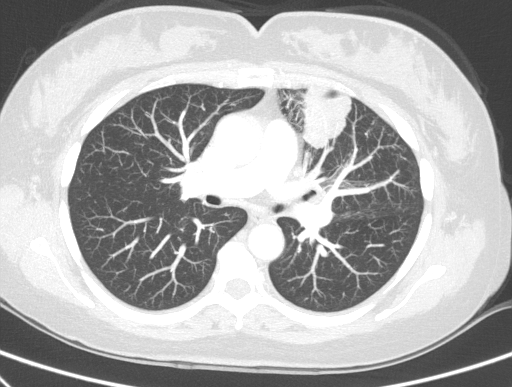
Thoracic CT, contrast-enhanced, 9 mm axial MIP, lung window.
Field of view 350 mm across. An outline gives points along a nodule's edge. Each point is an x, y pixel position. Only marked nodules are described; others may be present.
This projection shows a solid mass of about 44 by 35 mm in the left lung, anteriorly. Outline: 313,85 305,94 305,133 302,139 319,148 325,147 330,138 343,130 345,118 350,111 350,102 346,96 321,96 319,87.